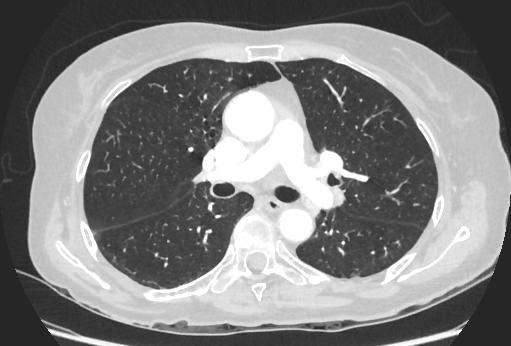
Thoracic CT, six axial slices from top to bottom, lung window settings.
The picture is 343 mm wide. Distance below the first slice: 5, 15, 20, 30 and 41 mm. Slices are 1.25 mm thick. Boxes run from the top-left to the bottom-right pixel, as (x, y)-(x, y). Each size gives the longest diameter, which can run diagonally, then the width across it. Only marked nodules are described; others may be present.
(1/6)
Solid lesion in the mid zone of the left lung, about 1.3 x 0.9 cm. Location on the image: (333, 187)-(344, 206).
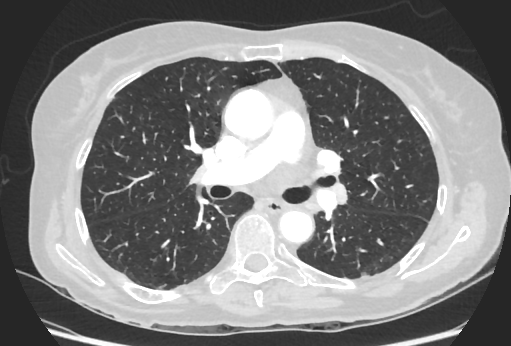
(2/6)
Solid lesion in the mid zone of the left lung, about 1.5 x 0.8 cm. Its bounding box is (334, 183)-(346, 204).
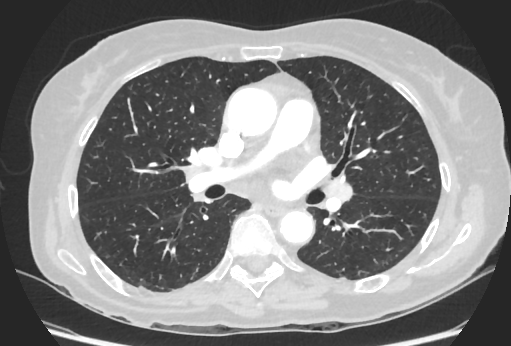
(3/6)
A solid lesion is seen in the mid zone of the left lung; it measures about 1.9 x 1.5 cm on this slice. It lies within (324, 179)-(351, 202).
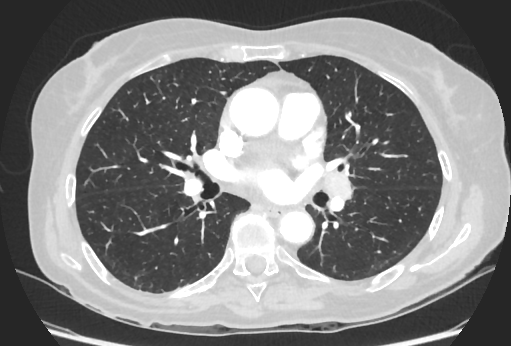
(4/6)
There is a solid lesion in the left mid lung, abutting the mediastinal or hilar structures, measuring about 2.2 x 1.8 cm. It lies within (324, 171)-(351, 201).
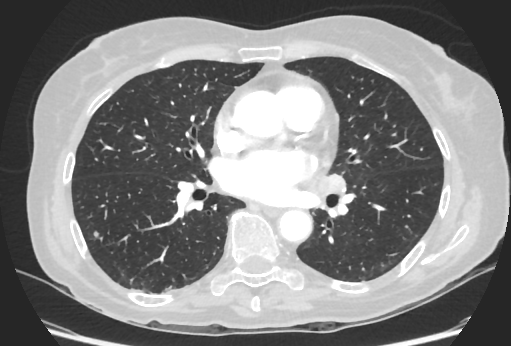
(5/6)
There is a solid lesion in the mid zone of the left lung, measuring about 1.7 x 1.6 cm. Its bounding box is (321, 175)-(345, 195).
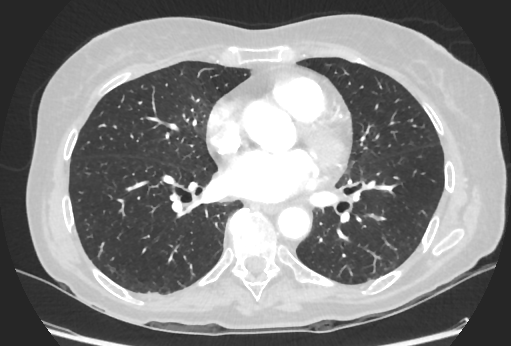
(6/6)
No nodule is marked on this slice.
IMPRESSION: Solid lesion in the left mid lung, up to 2.2 cm on these images.